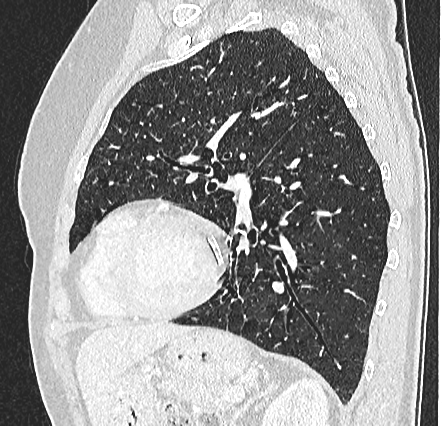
Chest CT with intravenous contrast, sagittal reconstruction, lung window.
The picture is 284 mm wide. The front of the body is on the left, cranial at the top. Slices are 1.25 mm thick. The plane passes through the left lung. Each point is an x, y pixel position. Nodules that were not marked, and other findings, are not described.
A nodule is seen in the left lower zone, posterior; it measures about 4 mm on this plane. It lies at (354, 257).